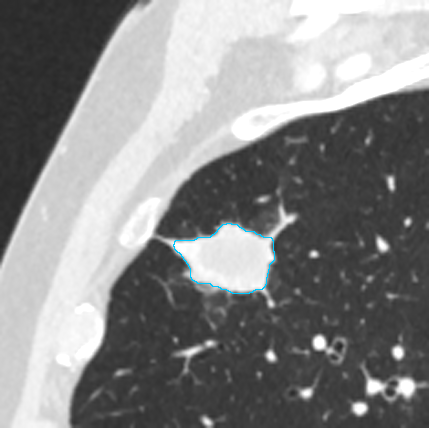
CT of the lungs, sagittal reconstruction, magnified, lung window (level -550, width 1400 HU).
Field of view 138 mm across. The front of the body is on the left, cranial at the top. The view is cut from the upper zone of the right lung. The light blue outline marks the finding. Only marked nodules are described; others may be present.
- Findings: This plane shows a solid mass of about 32 x 21 mm in the upper zone of the right lung.